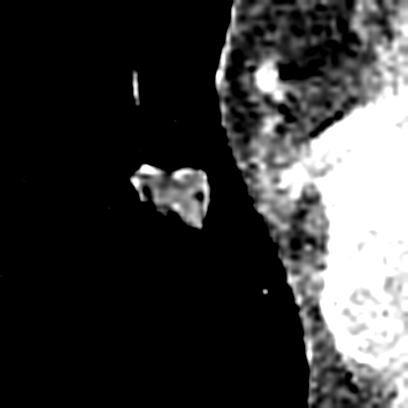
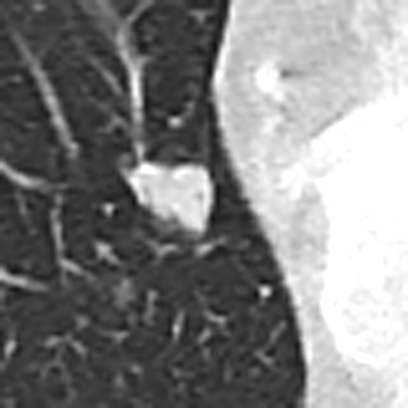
CT of the chest, enlarged axial image, shown in a soft-tissue window and a lung window.
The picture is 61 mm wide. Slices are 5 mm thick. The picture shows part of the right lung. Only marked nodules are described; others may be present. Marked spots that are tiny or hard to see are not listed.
On this image: There is a solid lung nodule in the right lung, measuring about 14 x 11 mm. It is of soft-tissue attenuation, about 20 HU.
Impression: Right lung: solid lung nodule, 14 mm.